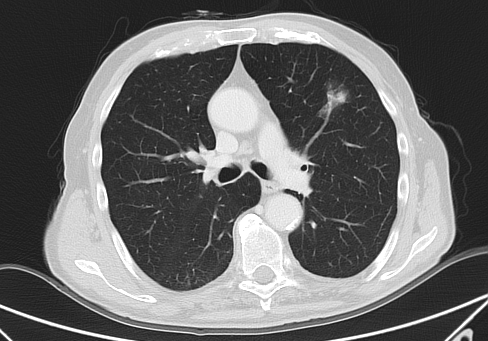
CT of the lungs, contrast-enhanced, series of six axial images, cranial to caudal, lung window (level -450, width 1500 HU).
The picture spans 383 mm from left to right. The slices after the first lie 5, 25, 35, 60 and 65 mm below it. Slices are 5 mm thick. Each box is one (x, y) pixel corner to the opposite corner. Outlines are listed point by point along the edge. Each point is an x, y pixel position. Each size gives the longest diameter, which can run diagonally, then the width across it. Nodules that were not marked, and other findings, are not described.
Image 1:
There is a nodule in the left lung, anteriorly, measuring about 1.7 x 1.1 cm. Outline: 343,92 338,92 335,96 332,97 331,103 332,110 335,106 343,103 346,99.
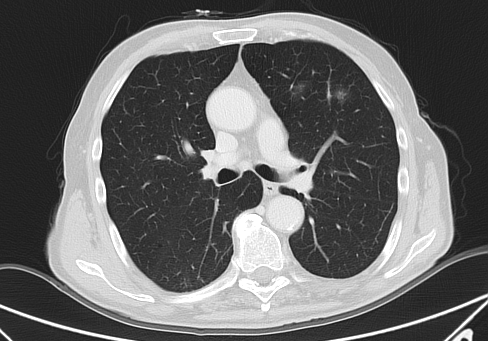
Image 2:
Two nodules are seen on this slice. (1) Nodule, 0.8 x 0.7 cm, in the left mid zone, anterior, within (296, 84) to (306, 92). (2) Nodule, 1.1 x 0.9 cm, in the left lung, anterior, within (336, 88) to (347, 100).
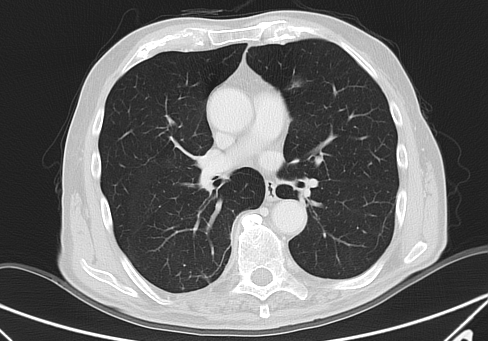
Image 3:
An irregular nodule or cluster of touching nodules is seen in the mid zone of the left lung, anterior; it measures about 1.1 x 0.8 cm on this slice. Location on the image: (291, 79) to (302, 88).
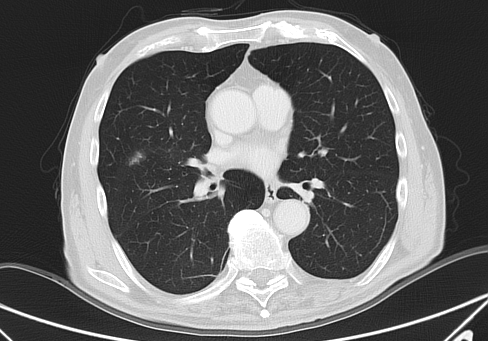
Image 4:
A nodule is seen in the right lung; it measures about 1.4 x 0.8 cm on this slice. Its outline runs through 141,153 137,151 133,155 129,165 132,163 138,162 142,159 143,156.
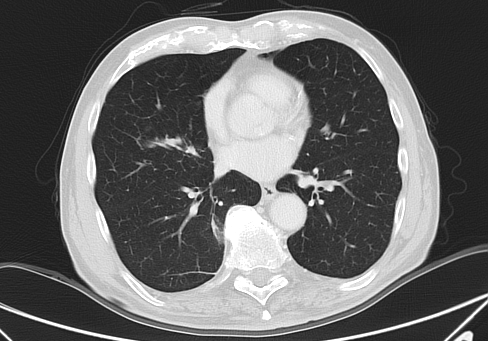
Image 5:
Nodule in the right lung, about 1.6 x 0.8 cm. Its outline runs through 182,143 182,140 180,139 179,136 170,137 163,140 165,143 170,144 181,144.
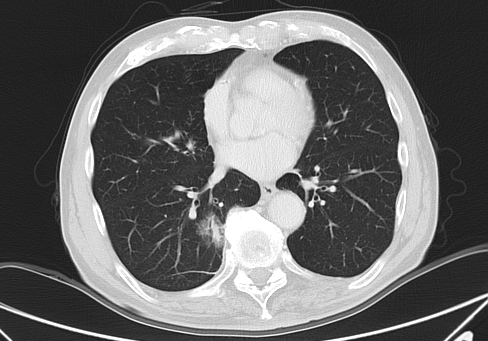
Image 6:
There is a nodule in the right lower lobe, posteriorly, measuring about 2.6 x 2.1 cm. Its edge follows 213,213 203,222 198,223 197,231 201,234 207,235 217,245 222,245 225,237 224,228 218,221 215,213.
IMPRESSION: These slices show multiple nodules in both lungs.